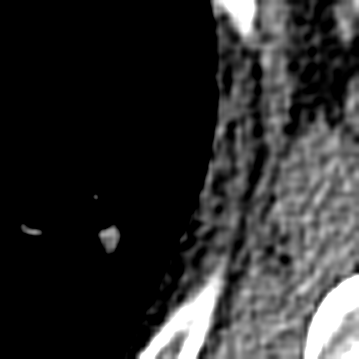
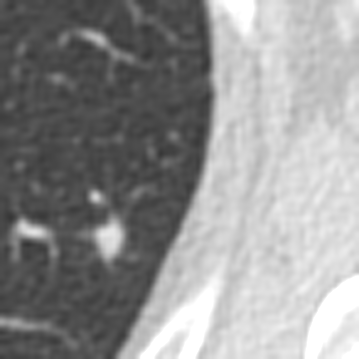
Chest CT, targeted axial slice, shown in a soft-tissue window and a lung window.
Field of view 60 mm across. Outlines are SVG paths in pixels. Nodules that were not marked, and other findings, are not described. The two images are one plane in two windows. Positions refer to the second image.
Solid nodule in the lung, peripheral, about 7 mm. It lies about 6 mm from the chest wall pleura. Outline: M116 218L94 233L110 264L120 260L132 241Z.